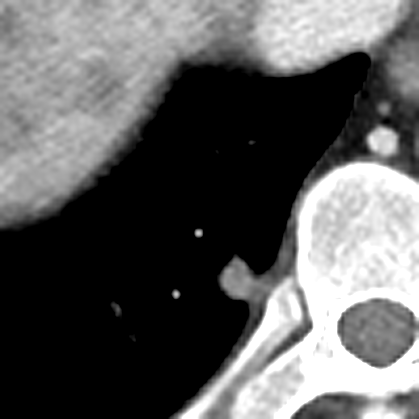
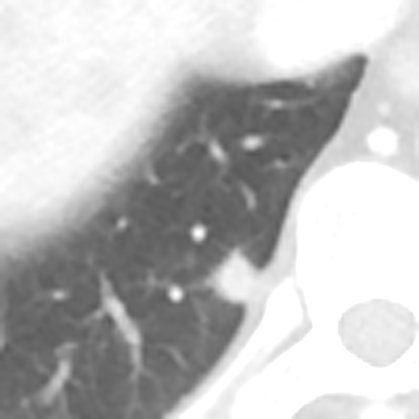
Chest CT, enlarged axial slice, shown in a soft-tissue window and a lung window.
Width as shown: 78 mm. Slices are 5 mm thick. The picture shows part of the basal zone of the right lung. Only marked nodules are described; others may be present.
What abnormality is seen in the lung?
This slice shows a rounded solid lung nodule of about 1.1 x 1.0 cm in the right basal zone.